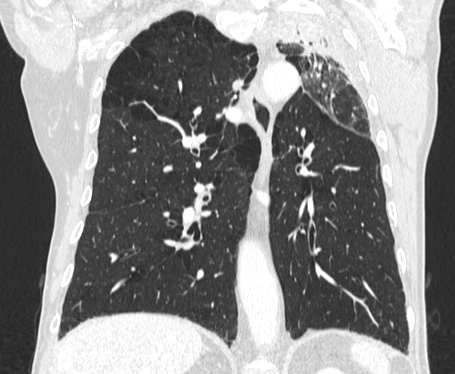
Thoracic CT, contrast-enhanced, coronal reformatted image, lung window settings.
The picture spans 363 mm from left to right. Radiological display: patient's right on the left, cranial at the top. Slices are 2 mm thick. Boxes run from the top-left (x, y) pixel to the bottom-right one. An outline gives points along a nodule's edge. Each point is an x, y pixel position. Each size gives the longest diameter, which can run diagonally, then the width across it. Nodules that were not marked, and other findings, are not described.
This plane shows at least two nodules. (1) Cluster of touching nodules or irregular nodule, 12 by 5 mm, outline 225,107 223,108 223,112 221,114 216,115 216,119 218,119 226,110. (2) 11 by 9 mm solid nodule, within (232, 80) to (243, 90).